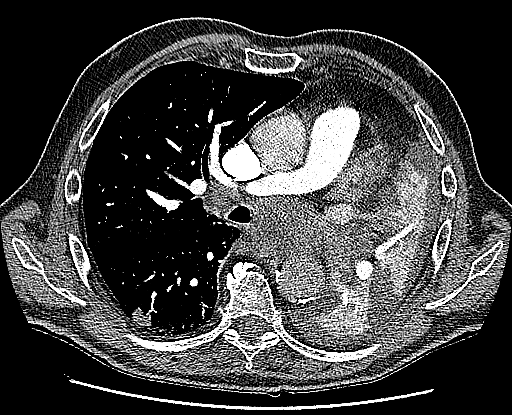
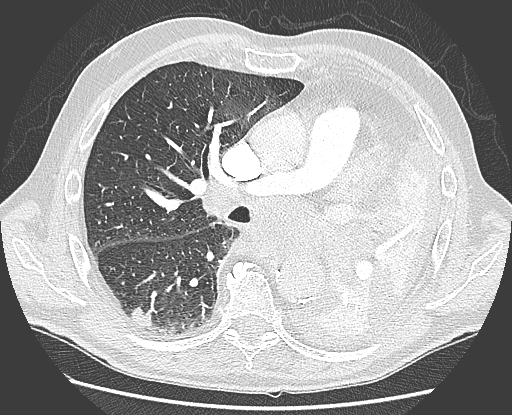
CT of the lungs, transverse slice, shown in a soft-tissue window and a lung window.
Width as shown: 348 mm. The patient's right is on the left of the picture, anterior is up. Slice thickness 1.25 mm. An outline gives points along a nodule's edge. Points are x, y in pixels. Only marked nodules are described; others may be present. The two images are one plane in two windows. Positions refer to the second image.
Solid nodule in the right lung, posterior, in contact with the chest wall pleura, about 16 x 12 mm. It is of soft-tissue attenuation, about 30 HU. Outline: 135,309 132,313 132,317 141,326 149,327 150,314 144,313 140,308.